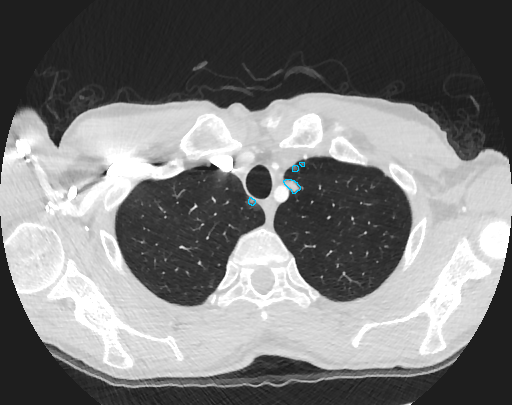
CT of the chest, contrast-enhanced, transverse slice, lung window.
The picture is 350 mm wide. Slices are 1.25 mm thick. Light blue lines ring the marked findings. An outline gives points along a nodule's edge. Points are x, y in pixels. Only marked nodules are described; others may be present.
FINDINGS: Four nodules are seen on this slice. (1) 0.4 x 0.4 cm nodule, anterior, at (251, 201). (2) 1.2 x 0.7 cm nodule in the left upper lung, anterior, against the mediastinum or hilum, outline (284, 181) (292, 189) (293, 192) (299, 188) (293, 181). (3) 0.4 x 0.3 cm nodule in the left upper zone, anterior, abutting the mediastinal or hilar structures, at (295, 168). (4) 0.3 x 0.2 cm nodule in the left upper lung, anteriorly, at (302, 164).
Conclusion: Four pulmonary nodules, the largest 1.2 cm on this slice.